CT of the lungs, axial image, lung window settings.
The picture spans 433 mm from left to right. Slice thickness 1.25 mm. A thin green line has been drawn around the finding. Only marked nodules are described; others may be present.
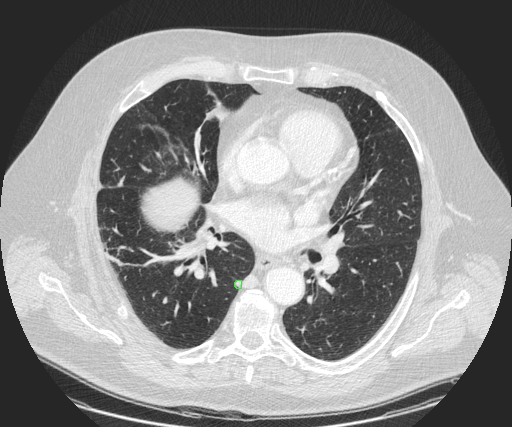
Findings: A nodule is seen in the right lung, posteriorly; it measures about 6 mm on this slice.
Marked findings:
Right lung: nodule, 6 mm in average diameter.